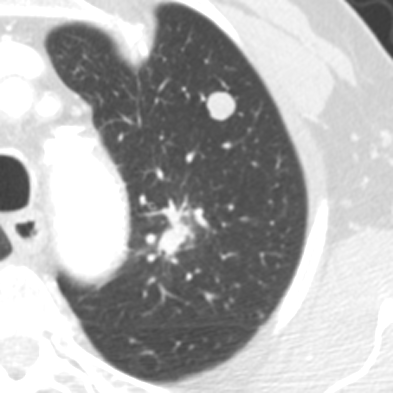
CT of the chest, transverse slice, magnified, lung window settings.
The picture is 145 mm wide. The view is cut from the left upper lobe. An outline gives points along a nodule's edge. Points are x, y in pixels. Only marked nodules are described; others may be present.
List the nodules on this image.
Two nodules are seen on this slice. (1) Solid mass, 20 by 11 mm, in the left upper lobe, outline 182,211 168,215 168,225 159,240 158,251 162,252 170,262 179,262 177,254 191,232 189,225 183,222. (2) Solid nodule, 12 by 12 mm, in the left lung, outline 211,92 206,99 206,108 210,117 215,120 231,118 236,110 234,97 229,92.